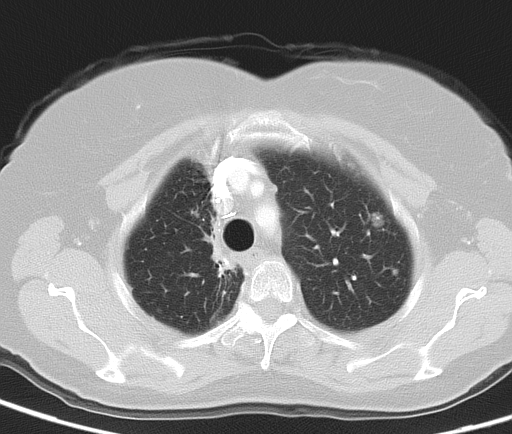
Thoracic CT, contrast-enhanced, six axial slices from top to bottom, lung window (level -450, width 1500 HU).
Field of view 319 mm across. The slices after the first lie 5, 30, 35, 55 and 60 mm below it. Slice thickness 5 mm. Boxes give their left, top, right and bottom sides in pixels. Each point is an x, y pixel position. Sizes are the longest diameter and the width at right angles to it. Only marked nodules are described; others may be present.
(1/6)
Two nodules are seen on this slice. (1) Solid nodule, 1.0 x 0.9 cm, in the upper zone of the left lung, within left=372, top=213, right=385, bottom=227. (2) Nodule, 0.5 x 0.5 cm, in the left upper zone, subpleural, within left=392, top=268, right=399, bottom=276.
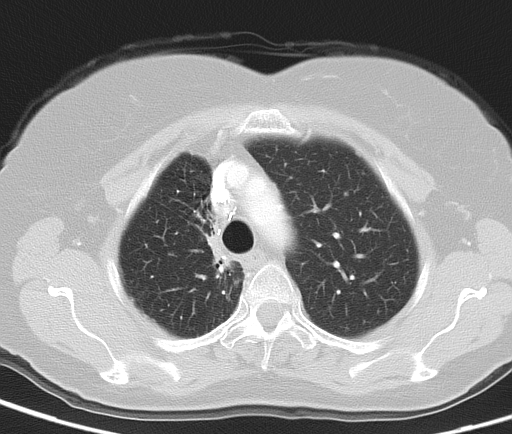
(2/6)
Nodule in the left upper lung, anterior, away from the chest wall, about 0.4 x 0.3 cm. It lies at (345, 194).
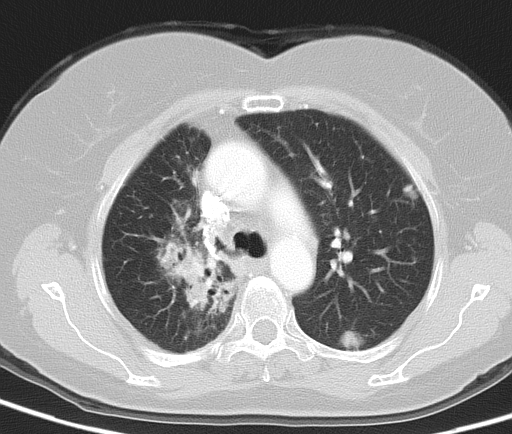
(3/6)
Two nodules are seen on this slice. (1) Solid nodule, 1.4 x 1.2 cm, in the left lung, posteriorly, against the costal pleura, within left=340, top=331, right=362, bottom=348. (2) 0.7 x 0.5 cm nodule in the left lung, within left=409, top=191, right=418, bottom=200.
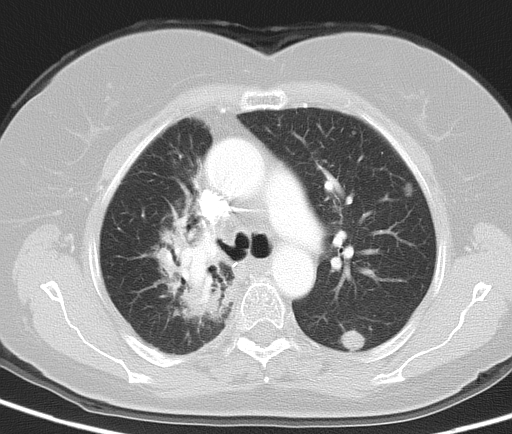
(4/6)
This slice shows two pulmonary nodules. (1) 1.6 x 1.3 cm solid nodule in the left lung, posteriorly, abutting the pleura, within left=341, top=331, right=365, bottom=351. (2) Nodule, 0.9 x 0.6 cm, in the left lung, peripheral, within left=404, top=183, right=412, bottom=196.
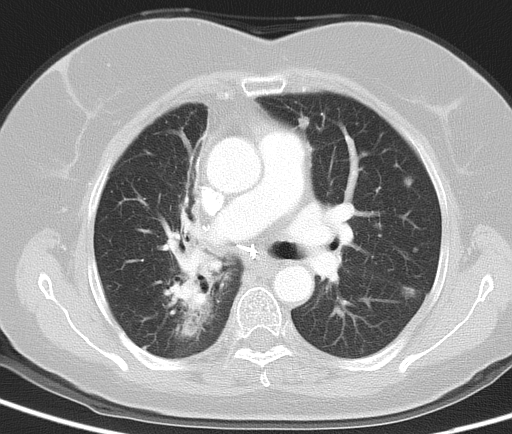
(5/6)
Four nodules are seen on this slice. (1) Nodule, 0.9 x 0.8 cm, in the left mid zone, anteriorly, within left=299, top=116, right=309, bottom=129. (2) Nodule, 0.5 x 0.5 cm, in the left mid lung, peripheral, within left=406, top=178, right=413, bottom=185. (3) Nodule, 0.8 x 0.7 cm, in the left mid zone, posteriorly, within left=405, top=288, right=415, bottom=298. (4) Nodule, 0.4 x 0.3 cm, in the left mid zone, within left=413, top=248, right=419, bottom=252.
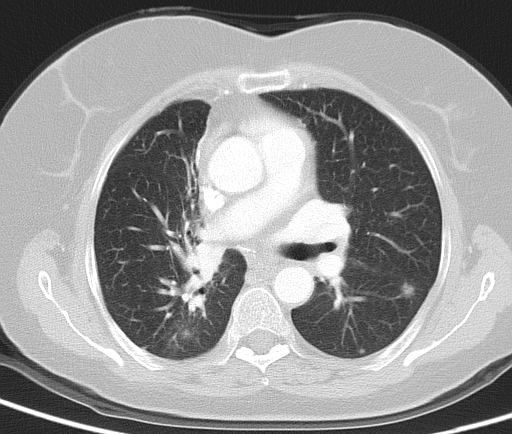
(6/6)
There are two pulmonary nodules on this slice. (1) 0.4 x 0.4 cm nodule in the left mid lung, posteriorly, at (362, 350). (2) Nodule, 1.2 x 1.1 cm, in the left mid lung, posterior, subpleural, within left=398, top=282, right=415, bottom=299.
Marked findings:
Multiple pulmonary nodules in the left lung.